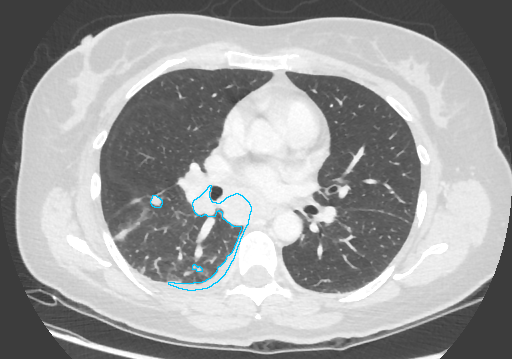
Chest CT, contrast-enhanced, axial image, lung window (level -600, width 1600 HU).
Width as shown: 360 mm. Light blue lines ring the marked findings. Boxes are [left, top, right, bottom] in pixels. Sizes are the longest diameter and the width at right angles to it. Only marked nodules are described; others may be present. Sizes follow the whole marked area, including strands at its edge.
Description: This slice shows at least three lesions. (1) Lung nodule, 8 mm, in the right lung, surrounded by aerated lung, within [151, 196, 161, 206]. (2) 6 by 3 mm cluster of touching nodules or irregular nodule in the right lung, posteriorly, within [193, 265, 201, 270]. (3) 80 by 49 mm irregular mass or group of merging nodules in the right lung, posterior, within [169, 186, 250, 289].
Summary: Multiple pulmonary lesions in the right lung, up to 80 mm here.